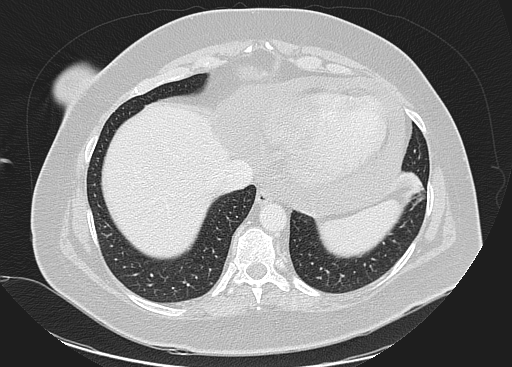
CT of the chest, contrast-enhanced, axial slice, lung window.
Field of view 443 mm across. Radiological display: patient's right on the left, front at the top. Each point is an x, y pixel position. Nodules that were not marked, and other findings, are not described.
{"findings": "There is a nodule in the right basal zone, posteriorly, measuring about 0.5 x 0.4 cm.", "position": "It lies at (185, 282).", "impression": "0.5 cm nodule in the right basal lung."}